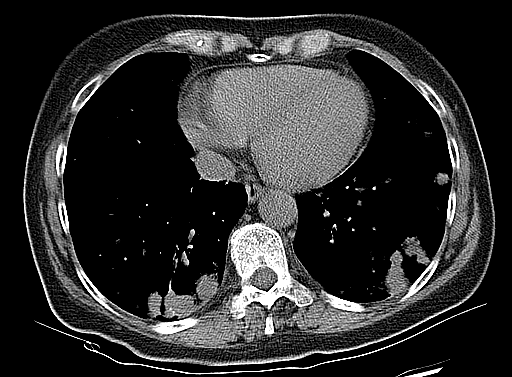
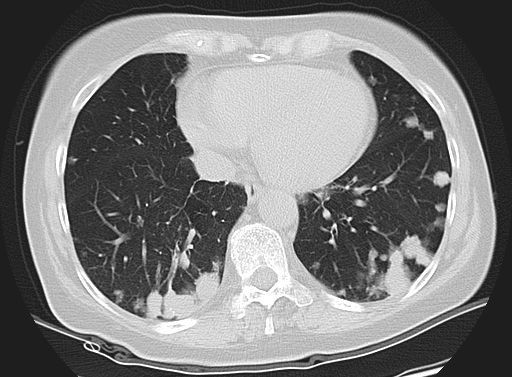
CT of the chest, transverse slice, shown in a soft-tissue window and a lung window.
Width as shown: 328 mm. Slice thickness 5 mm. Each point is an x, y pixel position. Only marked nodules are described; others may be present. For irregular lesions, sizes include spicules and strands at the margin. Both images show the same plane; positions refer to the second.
- Findings: This slice shows at least nine lesions. (1) 0.6 x 0.5 cm lung nodule in the right lower zone, in contact with the chest wall pleura, at (72, 160). (2) Irregular mass or group of merging nodules, 6.4 x 2.7 cm, in the right lower lobe, posteriorly, at (181, 307). (3) Lung nodule, 0.8 x 0.6 cm, in the left lower zone, posteriorly, at (315, 265). (4) Lung nodule, 0.6 x 0.5 cm, in the lower zone of the left lung, posteriorly, at (343, 292). (5) Lung nodule, 0.6 x 0.6 cm, in the left lower lung, anteriorly, at (372, 81). (6) Group of merging nodules or irregular mass, 5.4 x 3.2 cm, in the left lower lobe, posteriorly, in contact with the chest wall pleura, at (385, 274). (7) Cluster of touching nodules or irregular nodule, 2.3 x 1.0 cm, in the left lower zone, at (412, 122). (8) 1.1 x 1.0 cm lung nodule in the lower zone of the left lung, at (442, 178). (9) Lung nodule, 0.6 x 0.6 cm, in the left lower zone, abutting the pleura, at (441, 207).